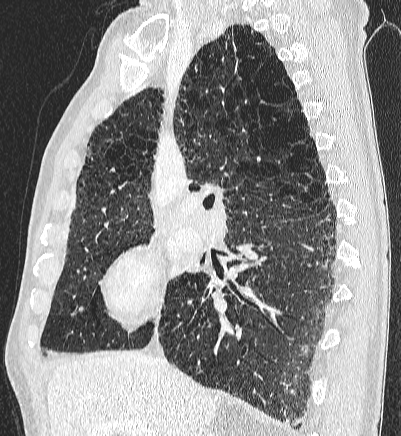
CT of the lungs with intravenous contrast, sagittal reformatted image, lung window (level -500, width 1500 HU).
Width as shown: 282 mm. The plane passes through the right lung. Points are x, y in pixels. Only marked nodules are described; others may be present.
This plane shows a pulmonary nodule of about 4 mm in the right lung, posteriorly. Location on the image: (325, 264).